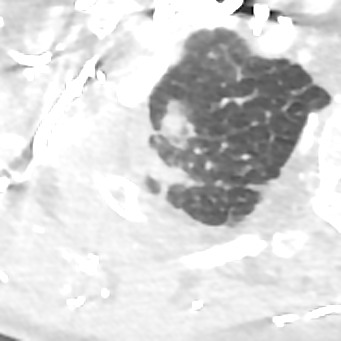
CT of the chest, six magnified axial slices from top to bottom, lung window.
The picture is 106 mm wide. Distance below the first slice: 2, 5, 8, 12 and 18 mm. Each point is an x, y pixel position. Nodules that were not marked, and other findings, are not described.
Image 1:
There is a solid nodule in the lung, measuring about 1.5 x 1.0 cm.
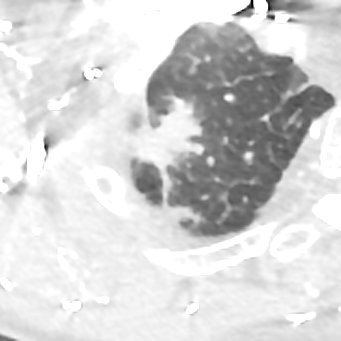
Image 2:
A solid nodule is seen in the lung; it measures about 2.2 x 1.4 cm on this slice.
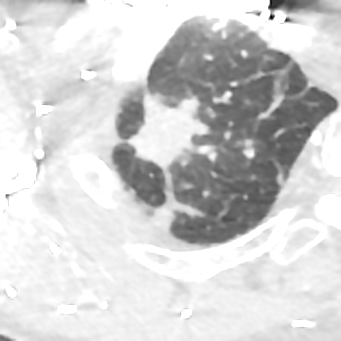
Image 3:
A solid nodule is seen in the lung; it measures about 2.4 x 2.2 cm on this slice. It is of uniform soft-tissue density and hides the vessels within it.
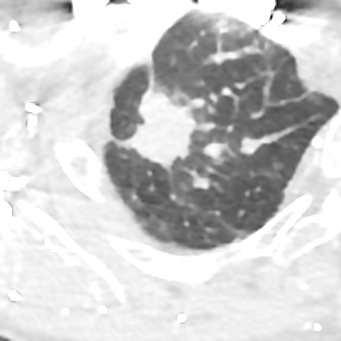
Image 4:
Solid nodule in the lung, about 2.3 x 2.0 cm.
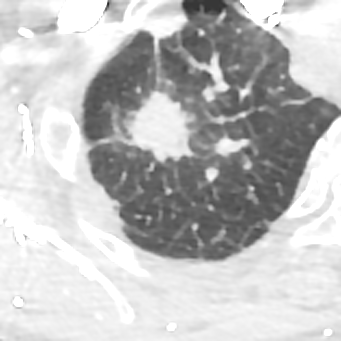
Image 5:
There are two pulmonary nodules on this slice. (1) 2.1 x 1.8 cm solid nodule, at (160, 125). (2) 1.4 x 1.0 cm solid nodule, at (169, 18).
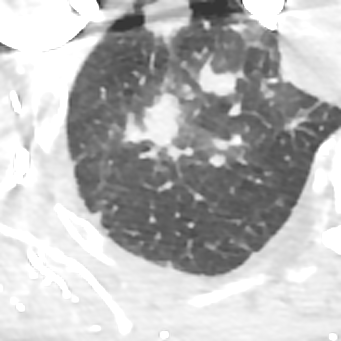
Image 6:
Two nodules are seen on this slice. (1) 0.4 x 0.3 cm nodule, at (97, 218). (2) 2.0 x 1.4 cm solid nodule, at (157, 126).
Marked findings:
Multiple pulmonary nodules.